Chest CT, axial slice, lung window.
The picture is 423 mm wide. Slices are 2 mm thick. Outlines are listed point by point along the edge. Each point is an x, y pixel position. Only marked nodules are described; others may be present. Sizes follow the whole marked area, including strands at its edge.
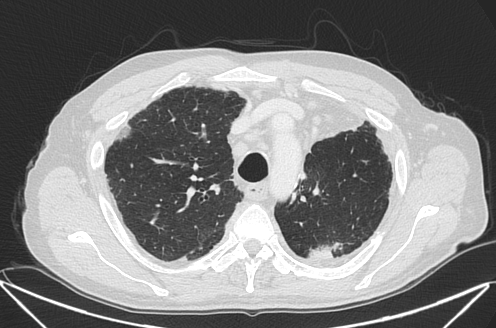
{"findings": "Nodule in the right upper lobe, anteriorly, about 17 by 10 mm. This slice passes near its upper edge.", "position": "(130, 127) (126, 126) (120, 130) (120, 132) (116, 135) (115, 140) (119, 138) (120, 141) (121, 141) (123, 137) (127, 138) (126, 135) (128, 134) (130, 130)."}